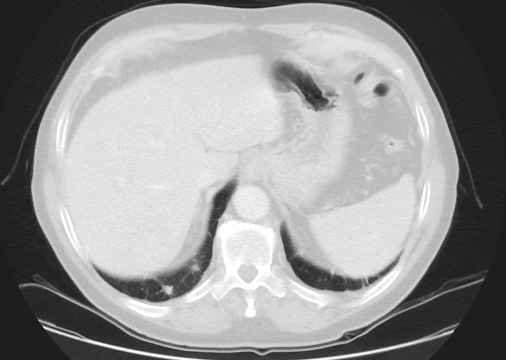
CT of the lungs with intravenous contrast, axial slice, lung window (level -450, width 1500 HU).
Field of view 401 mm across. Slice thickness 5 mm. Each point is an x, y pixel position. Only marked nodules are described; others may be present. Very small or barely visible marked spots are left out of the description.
- Findings: There is a lung nodule in the lower zone of the right lung, measuring about 8 mm.
- Position: (195, 269).